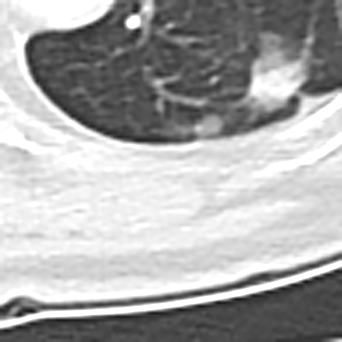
CT of the chest, enlarged axial slice, lung window.
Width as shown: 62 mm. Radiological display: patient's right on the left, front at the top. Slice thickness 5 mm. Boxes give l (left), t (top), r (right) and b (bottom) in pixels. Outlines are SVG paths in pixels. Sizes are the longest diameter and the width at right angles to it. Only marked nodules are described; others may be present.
Findings: There are two pulmonary nodules on this slice. (1) Nodule, 0.6 x 0.4 cm, within l=193, t=115, r=222, b=135. (2) Solid nodule, 1.7 x 1.1 cm, outline M278 31L260 34L251 92L239 106L251 113L253 121L282 106L309 72L306 61L289 50Z.
Summary: Multiple pulmonary nodules, up to 1.7 cm here.